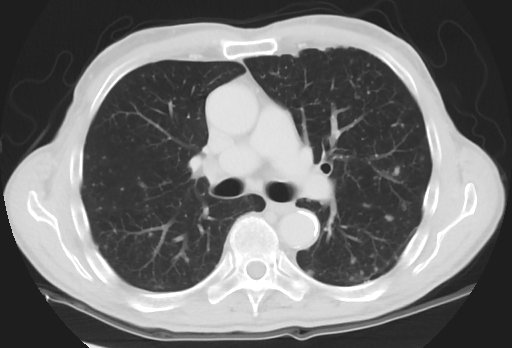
CT of the chest with intravenous contrast, axial slice at the level of the middle lung zones, lung window settings.
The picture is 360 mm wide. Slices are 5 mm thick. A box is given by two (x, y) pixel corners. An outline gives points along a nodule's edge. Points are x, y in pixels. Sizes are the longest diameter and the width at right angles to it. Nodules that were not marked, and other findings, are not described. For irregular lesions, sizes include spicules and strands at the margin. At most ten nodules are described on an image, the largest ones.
Description: Numerous pulmonary nodules are seen on this slice. (1) Nodule, 4 mm, in the mid zone of the right lung, at (104, 157). (2) Nodule, 5 by 3 mm, in the right mid lung, away from the chest wall, at (121, 188). (3) Nodule, 7 by 4 mm, in the mid zone of the right lung, surrounded by aerated lung, within (139, 182)-(148, 188). (4) Nodule, 6 mm, in the mid zone of the left lung, posterior, abutting the mediastinal or hilar structures, within (307, 270)-(315, 277). (5) Nodule, 7 by 5 mm, in the mid zone of the left lung, posteriorly, within (349, 256)-(357, 264). (6) 23 by 8 mm irregular nodule or cluster of touching nodules in the left mid lung, posterior, outline (379, 268) (376, 267) (369, 275) (364, 275) (364, 271) (360, 271) (360, 275) (349, 277) (349, 280) (368, 280) (379, 271). (7) 5 mm nodule in the left mid zone, posteriorly, within (368, 253)-(374, 258). (8) Nodule, 10 by 6 mm, in the mid zone of the left lung, away from the chest wall, within (383, 214)-(396, 222). (9) Nodule, 9 by 5 mm, in the left mid zone, away from the chest wall, within (392, 165)-(401, 175). (10) 7 mm nodule in the left mid zone, peripheral, within (401, 201)-(408, 211).
IMPRESSION: Multiple pulmonary nodules in both lungs, up to 23 mm here.